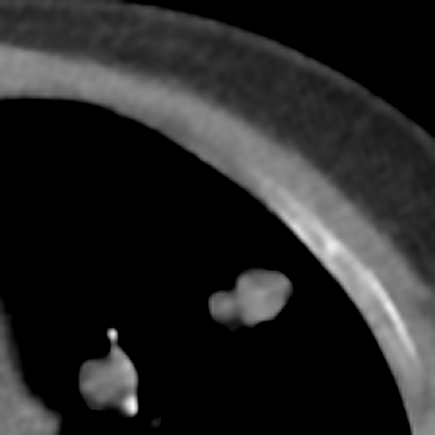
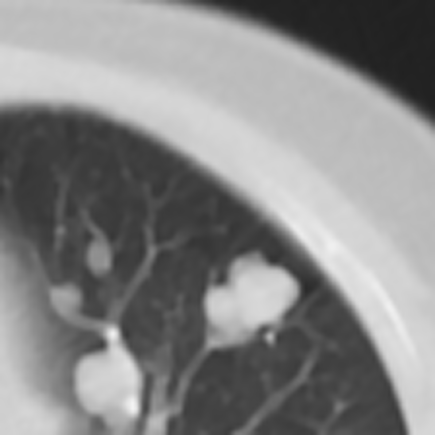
Chest CT, targeted transverse slice, mediastinal window, then lung window.
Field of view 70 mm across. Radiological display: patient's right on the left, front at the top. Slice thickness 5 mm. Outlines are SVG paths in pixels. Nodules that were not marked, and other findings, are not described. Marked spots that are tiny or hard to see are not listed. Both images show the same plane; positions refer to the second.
{"findings": "This slice shows at least three nodules. (1) 8 by 5 mm nodule, outline M63 284L58 311L83 328L80 285Z. (2) Nodule, 7 by 5 mm, surrounded by aerated lung, outline M96 233L86 242L82 258L94 274L105 275L112 267V252Z. (3) 18 by 14 mm solid nodule, subpleural, outline M297 280L242 253L206 289L199 336L215 349L254 344L298 304Z.", "impression": "Multiple pulmonary nodules, up to 18 mm here."}